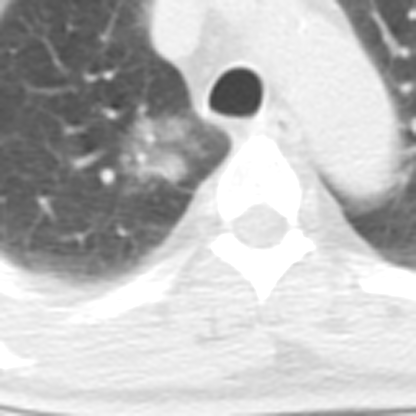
Thoracic CT, six enlarged axial slices from top to bottom, lung window (level -600, width 1500 HU).
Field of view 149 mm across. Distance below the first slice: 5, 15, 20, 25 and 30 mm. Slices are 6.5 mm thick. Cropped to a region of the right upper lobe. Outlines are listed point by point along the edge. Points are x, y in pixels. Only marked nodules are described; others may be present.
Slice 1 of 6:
There is a solid mass in the right upper lobe, measuring about 3.1 x 2.7 cm. Outline: 188,115 167,111 142,118 128,129 121,164 138,182 177,186 189,171 186,159 205,155.
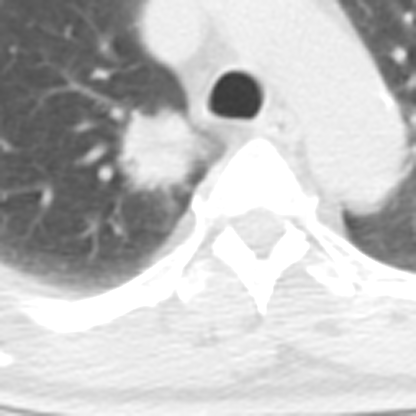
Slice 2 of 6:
About 3.8 x 3.3 cm here. It is dense throughout, with no ground-glass part. Its edge follows 136,108 115,152 121,180 132,192 169,195 188,182 218,152 218,145 204,137 179,109 159,105 147,115.
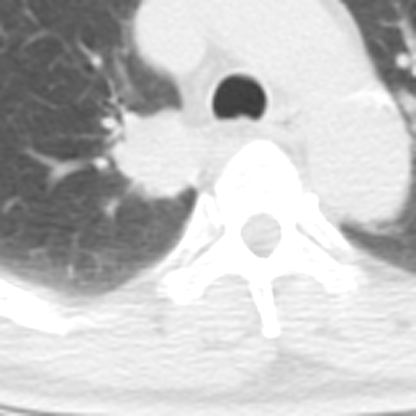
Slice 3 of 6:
About 3.7 x 3.4 cm here. Its edge follows 174,108 166,108 154,118 143,118 126,109 121,114 121,135 111,156 128,188 146,202 182,195 205,172 205,145 186,129 182,113.
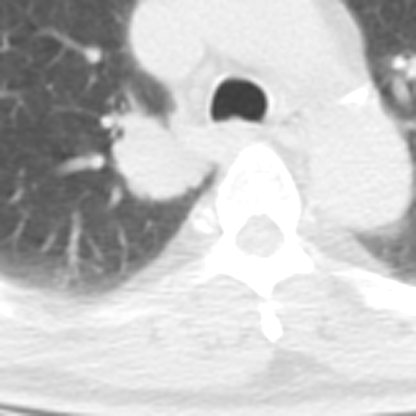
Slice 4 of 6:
About 4.3 x 3.1 cm here. Outline: 106,118 107,127 121,132 112,141 111,160 134,201 142,205 168,205 192,195 208,182 212,162 187,150 163,120 148,114 142,105.
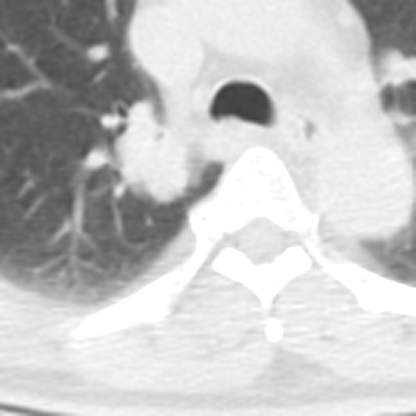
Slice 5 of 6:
At this level it is about 4.0 x 3.2 cm. Its edge follows 143,98 131,106 128,124 115,139 115,168 118,178 136,199 152,205 175,205 202,188 205,158 175,128 161,127 156,121 156,103 150,98.
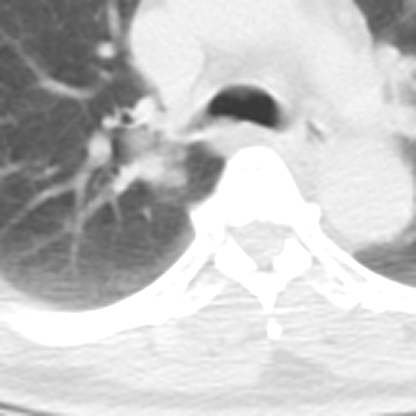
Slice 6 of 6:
About 2.9 x 1.9 cm here. Its outline runs through 125,135 121,147 128,156 131,168 142,179 165,192 175,192 189,184 189,149 185,145 175,144 149,128 135,128.
Summary: Solid mass in the right upper lobe, up to 4.3 cm on these images. A lung mass over 3 cm is treated as cancer until proven otherwise and usually needs PET/CT and tissue sampling.